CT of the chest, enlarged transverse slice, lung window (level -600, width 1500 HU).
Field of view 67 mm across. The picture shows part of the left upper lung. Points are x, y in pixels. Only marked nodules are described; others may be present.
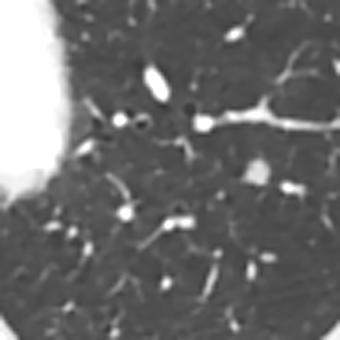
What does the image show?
Solid lung nodule in the upper zone of the left lung, about 6 x 4 mm.
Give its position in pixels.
Position: (257, 175).